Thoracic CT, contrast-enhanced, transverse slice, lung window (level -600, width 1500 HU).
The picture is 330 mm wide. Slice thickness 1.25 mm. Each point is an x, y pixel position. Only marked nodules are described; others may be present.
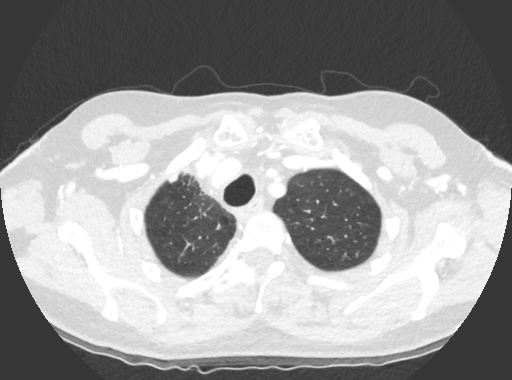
A solid nodule is seen in the right apical lung, anterior; it measures about 9 x 4 mm on this slice. Location on the image: (174, 179).